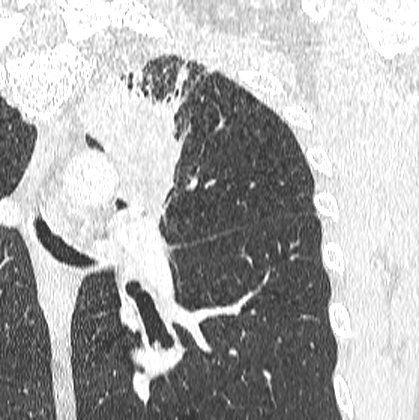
CT of the lungs, coronal reformat, magnified, lung window (level -600, width 1500 HU).
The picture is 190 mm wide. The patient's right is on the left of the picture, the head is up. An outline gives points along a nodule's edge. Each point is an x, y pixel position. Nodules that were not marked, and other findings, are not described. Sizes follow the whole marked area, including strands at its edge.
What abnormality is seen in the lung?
This plane shows a solid mass of about 67 by 54 mm in the lung.
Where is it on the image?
Its edge follows 116,69 97,80 79,110 117,163 121,201 161,206 183,147 175,119 189,73 182,69 175,103 167,105 136,90 140,66.
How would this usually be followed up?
A lung mass over 3 cm is treated as cancer until proven otherwise and usually needs PET/CT and tissue sampling.